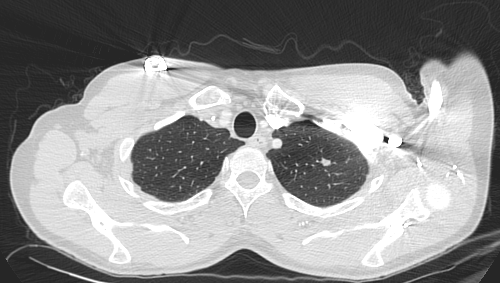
Chest CT, transverse slice, lung window.
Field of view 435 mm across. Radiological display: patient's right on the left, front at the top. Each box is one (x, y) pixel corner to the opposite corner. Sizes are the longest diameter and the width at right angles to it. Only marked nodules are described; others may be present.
{"findings": "Solid pulmonary nodule in the upper zone of the left lung, away from the chest wall, about 8 mm.", "position": "Its bounding box is (321, 158) to (330, 166)."}